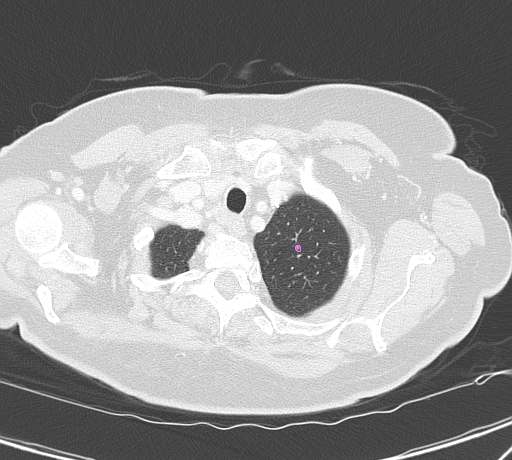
CT of the lungs, contrast-enhanced, transverse slice, lung window (level -600, width 1600 HU).
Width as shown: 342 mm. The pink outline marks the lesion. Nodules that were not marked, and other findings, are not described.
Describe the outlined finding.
This slice shows a nodule of about 0.3 x 0.2 cm in the left upper zone, away from the chest wall.